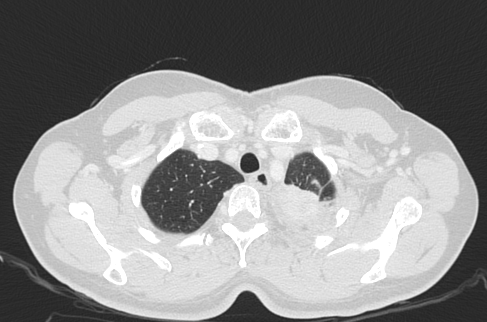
Thoracic CT, an overview slice, then enlarged views.
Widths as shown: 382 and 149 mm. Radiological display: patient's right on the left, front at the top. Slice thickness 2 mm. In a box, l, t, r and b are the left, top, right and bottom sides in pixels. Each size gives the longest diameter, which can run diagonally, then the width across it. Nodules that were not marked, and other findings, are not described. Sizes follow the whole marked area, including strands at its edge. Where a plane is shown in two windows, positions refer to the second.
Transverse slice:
A solid lung mass is seen in the left upper lobe; it measures about 5.0 x 4.9 cm on this slice. Its bounding box is l=282, t=176, r=340, b=232.
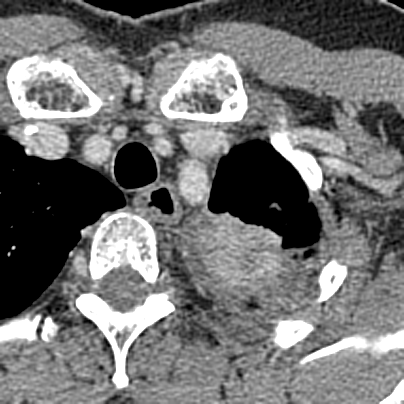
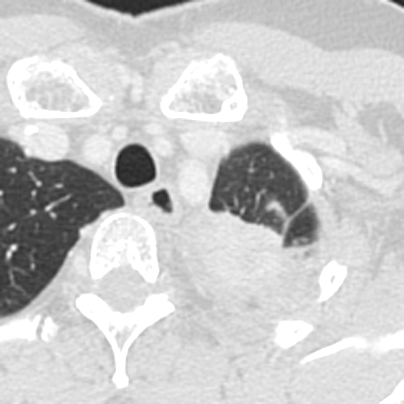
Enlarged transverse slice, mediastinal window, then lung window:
About 5.0 x 4.9 cm here. It is dense throughout, with no ground-glass part. It is of soft-tissue attenuation, about 60 HU. Its bounding box is l=204, t=195, r=329, b=314.
Conclusion: Solid lung mass in the left upper lobe, up to 5.0 cm on these images.